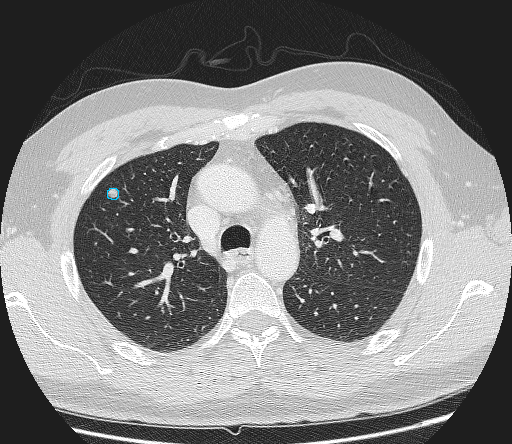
Thoracic CT, contrast-enhanced, axial slice, lung window.
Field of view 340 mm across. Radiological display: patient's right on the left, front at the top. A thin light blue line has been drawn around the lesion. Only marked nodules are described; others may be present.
Description: Solid lung nodule in the right upper lobe, anterior, peripheral, about 7 mm. It is of uniform soft-tissue density and hides the vessels within it.
Impression: Solid lung nodule in the right upper lobe, 7 mm in average diameter.